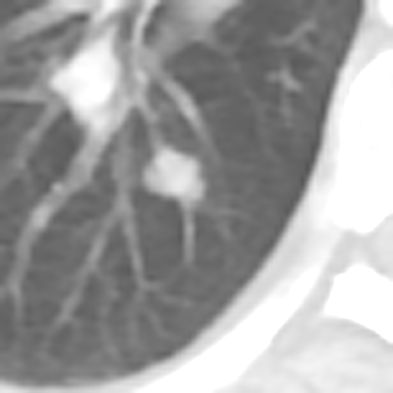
Chest CT, magnified axial image, lung window.
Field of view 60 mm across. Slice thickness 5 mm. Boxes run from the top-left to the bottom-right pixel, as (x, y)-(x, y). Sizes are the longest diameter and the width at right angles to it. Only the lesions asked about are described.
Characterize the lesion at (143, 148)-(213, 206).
Nodule in the lung, away from the chest wall, about 1.1 x 0.8 cm.